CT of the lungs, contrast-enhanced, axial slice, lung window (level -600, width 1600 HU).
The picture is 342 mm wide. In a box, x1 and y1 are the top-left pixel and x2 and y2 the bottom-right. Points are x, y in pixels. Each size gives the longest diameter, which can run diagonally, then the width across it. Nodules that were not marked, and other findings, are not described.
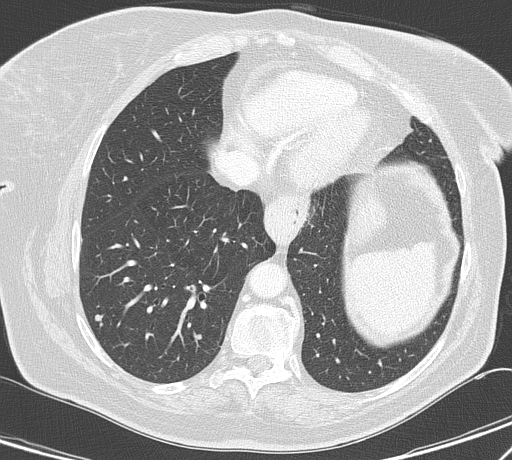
Description: This slice shows two pulmonary nodules. (1) Pulmonary nodule, 9 by 5 mm, in the right lower zone, posteriorly, peripheral, within x1=95 y1=315 x2=103 y2=327. (2) 4 mm pulmonary nodule in the lower zone of the right lung, posteriorly, surrounded by aerated lung, at (200, 337).
Summary: Two pulmonary nodules in the right lung, the largest 9 mm on this slice.